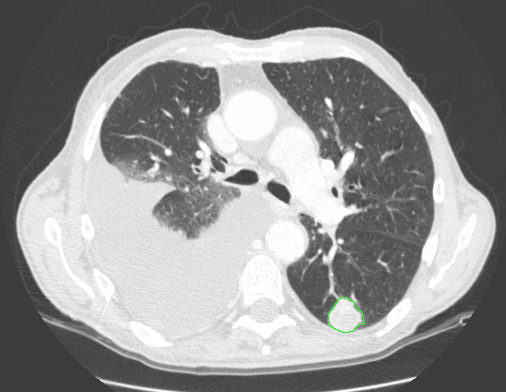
Chest CT, axial slice, lung window.
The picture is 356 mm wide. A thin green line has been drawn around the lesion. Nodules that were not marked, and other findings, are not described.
There is a round solid lung mass in the left lung, posterior, against the costal pleura, measuring about 25 x 23 mm.